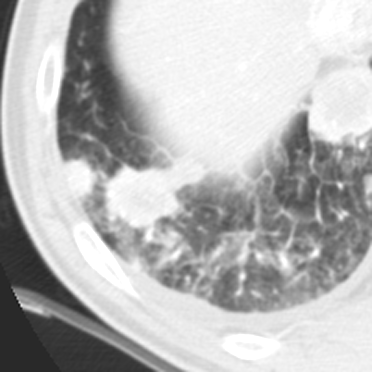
Chest CT, enlarged axial image, lung window (level -550, width 1400 HU).
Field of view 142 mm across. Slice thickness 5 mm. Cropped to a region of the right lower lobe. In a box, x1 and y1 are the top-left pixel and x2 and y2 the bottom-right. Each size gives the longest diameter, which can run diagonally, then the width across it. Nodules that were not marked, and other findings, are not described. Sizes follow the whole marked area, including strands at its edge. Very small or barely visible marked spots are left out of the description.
A group of merging nodules or irregular mass is seen in the right lower lobe; it measures about 5.4 x 2.7 cm on this slice. It is of uniform soft-tissue density and hides the vessels within it. Position: x1=67 y1=161 x2=208 y2=228.